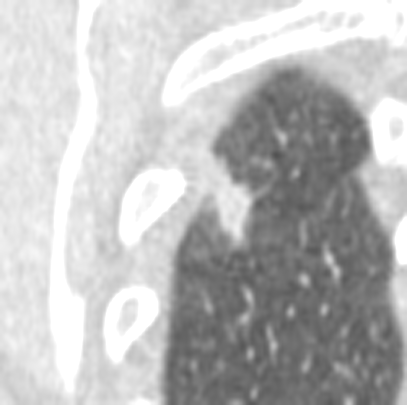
Chest CT, targeted coronal reformat, lung window.
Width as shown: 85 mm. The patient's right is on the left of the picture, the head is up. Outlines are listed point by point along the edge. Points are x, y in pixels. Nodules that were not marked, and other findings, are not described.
Findings: This plane shows a solid nodule of about 18 by 12 mm in the lung. It is of uniform soft-tissue density and hides the vessels within it. Its edge follows 211,162 196,179 196,204 201,209 216,209 222,231 234,242 244,242 253,223 253,197 232,181 226,162.
Conclusion: 18 mm solid nodule in the lung.